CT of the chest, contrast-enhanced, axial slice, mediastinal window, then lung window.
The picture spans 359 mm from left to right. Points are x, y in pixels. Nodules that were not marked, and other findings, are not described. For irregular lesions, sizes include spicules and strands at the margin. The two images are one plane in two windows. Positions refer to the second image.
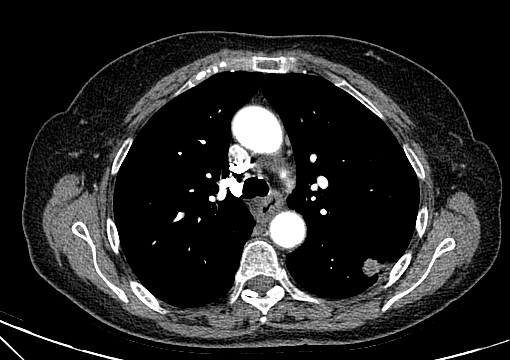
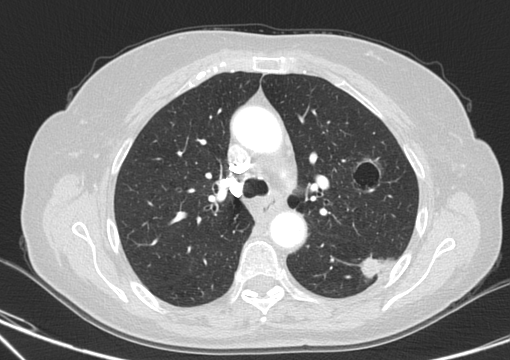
{"findings": "An irregularly shaped solid nodule is seen in the left lung, posterior, abutting the pleura; it measures about 2.5 x 2.0 cm on this slice.", "appearance": "It is dense throughout, with no ground-glass part.", "position": "It lies at (371, 267).", "impression": "Left lung: solid nodule, 2.5 cm."}